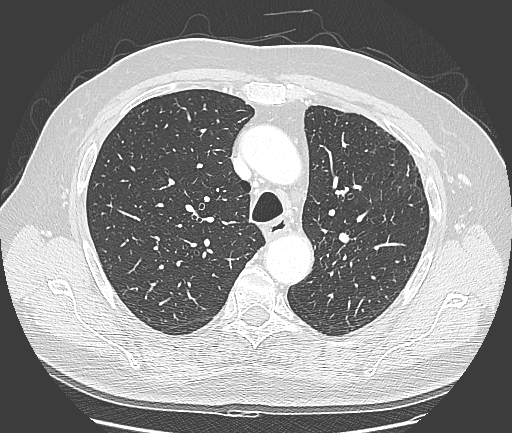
CT of the lungs, contrast-enhanced, six axial slices from top to bottom, lung window (level -600, width 1600 HU).
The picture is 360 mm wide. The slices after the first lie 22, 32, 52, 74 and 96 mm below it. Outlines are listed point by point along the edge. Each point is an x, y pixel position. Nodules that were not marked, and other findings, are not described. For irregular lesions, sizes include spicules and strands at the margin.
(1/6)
No marked nodule on this slice.
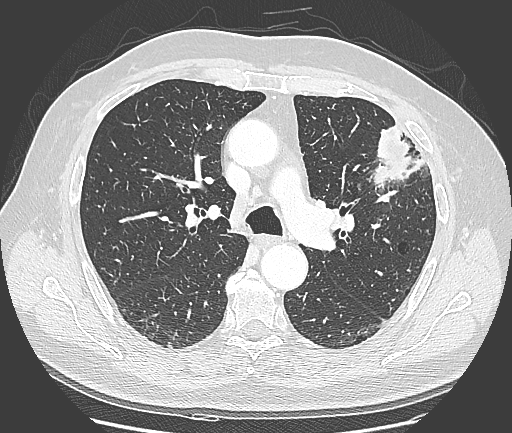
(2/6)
A solid mass is seen in the left mid zone, anteriorly; it measures about 4.7 x 3.5 cm on this slice. It is larger on the slices below. Its edge follows (396, 124) (387, 130) (381, 129) (373, 183) (382, 189) (392, 180) (409, 178) (423, 166) (420, 156) (409, 153) (411, 145) (406, 138) (401, 139) (403, 132).
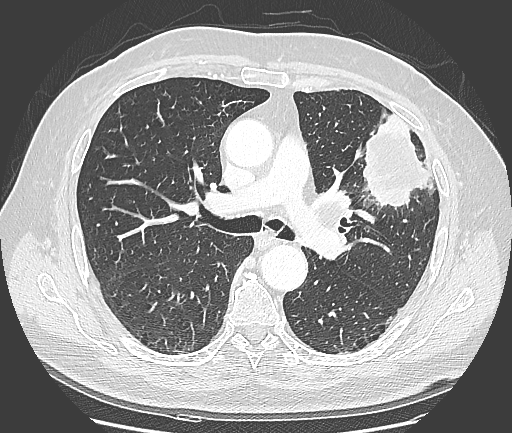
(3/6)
There is a lobulated or irregular solid mass in the mid zone of the left lung, anteriorly, measuring about 7.2 x 5.2 cm. Outline: (385, 110) (381, 119) (387, 121) (367, 143) (363, 190) (377, 201) (378, 211) (388, 205) (408, 206) (416, 189) (426, 188) (429, 195) (436, 189) (428, 157) (419, 161) (411, 128).
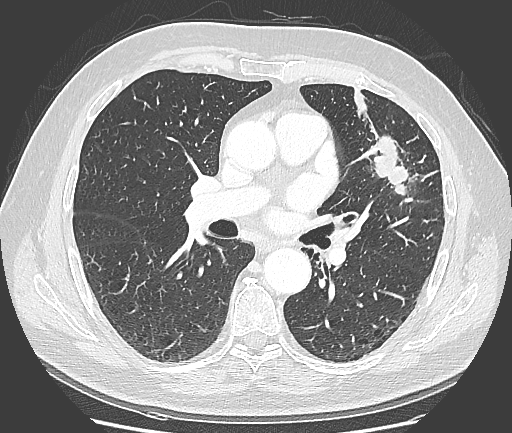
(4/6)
This slice shows a solid mass of about 4.5 x 2.2 cm in the left mid lung, anterior. It is larger on the slices above. Outline: (384, 135) (369, 150) (381, 154) (374, 158) (375, 170) (405, 195) (406, 186) (400, 183) (408, 173) (396, 165) (396, 148).
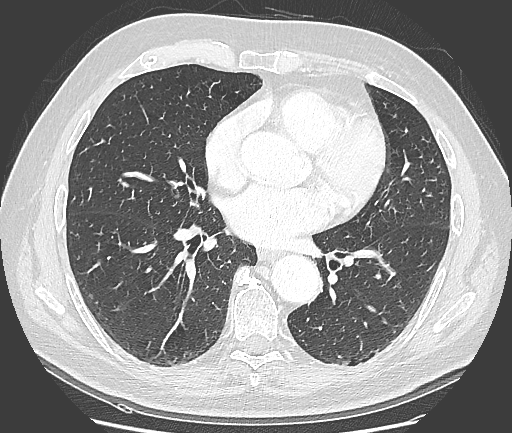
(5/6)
No marked nodule on this slice.
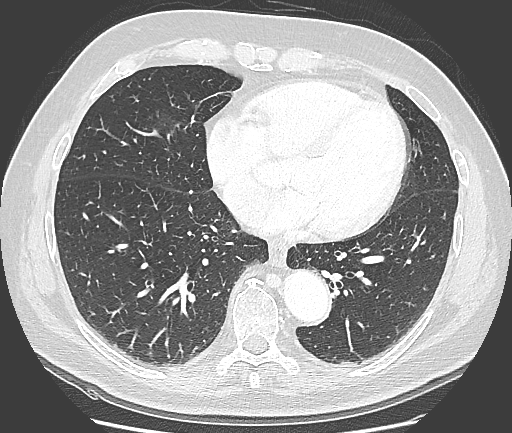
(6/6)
No nodule is marked on this slice.
IMPRESSION: Solid mass in the left mid lung. It has a volume of about 63 mL and a craniocaudal extent of 40 mm.